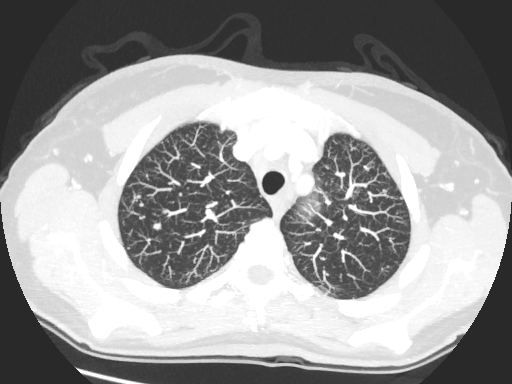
Chest CT, axial MIP over 10 mm, lung window.
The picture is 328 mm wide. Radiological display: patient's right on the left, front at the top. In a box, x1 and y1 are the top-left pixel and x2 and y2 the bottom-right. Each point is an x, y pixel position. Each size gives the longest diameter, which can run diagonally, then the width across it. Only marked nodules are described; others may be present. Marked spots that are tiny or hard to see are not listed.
On this image: At least five nodules are seen on this projection. (1) 4 mm pulmonary nodule in the upper zone of the right lung, at (139, 196). (2) Pulmonary nodule, 4 mm, in the right upper lung, at (142, 205). (3) 6 mm pulmonary nodule in the right upper zone, within x1=153 y1=223 x2=161 y2=231. (4) 4 mm pulmonary nodule in the right upper lung, within x1=162 y1=209 x2=168 y2=214. (5) 3 mm pulmonary nodule in the upper zone of the left lung, at (384, 191).
Conclusion: Multiple pulmonary nodules in both lungs, up to 6 mm here.